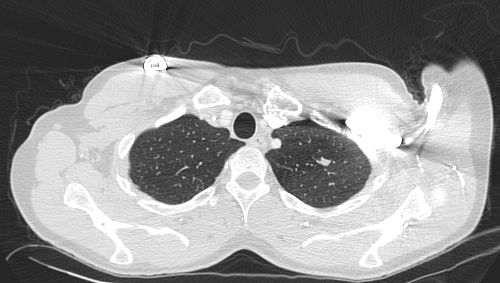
CT of the lungs, contrast-enhanced, an overview slice, then enlarged views.
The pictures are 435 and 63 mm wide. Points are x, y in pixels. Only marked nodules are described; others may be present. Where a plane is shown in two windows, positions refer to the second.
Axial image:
There is a solid nodule in the upper zone of the left lung, surrounded by aerated lung, measuring about 12 by 8 mm. It lies at (324, 162).
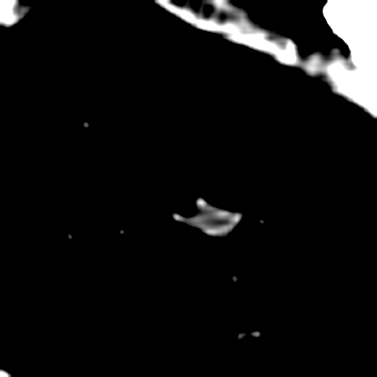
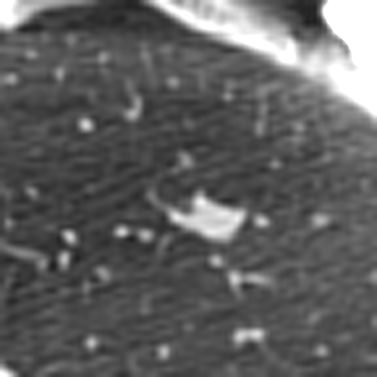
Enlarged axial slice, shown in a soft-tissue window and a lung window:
About 12 by 8 mm here.
Summary: Solid nodule in the left upper lung, up to 12 mm on these images.